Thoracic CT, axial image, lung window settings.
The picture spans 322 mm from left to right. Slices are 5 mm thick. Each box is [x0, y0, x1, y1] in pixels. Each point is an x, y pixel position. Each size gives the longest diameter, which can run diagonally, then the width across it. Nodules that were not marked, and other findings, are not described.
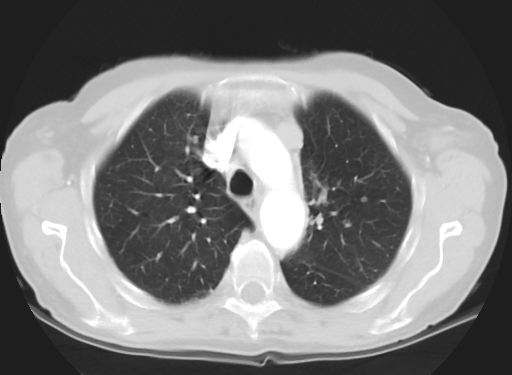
There are two pulmonary nodules on this slice. (1) 0.6 x 0.4 cm lung nodule in the upper zone of the right lung, anteriorly, at (195, 139). (2) Lung nodule, 0.4 x 0.4 cm, in the upper zone of the left lung, surrounded by aerated lung, within [361, 197, 367, 202].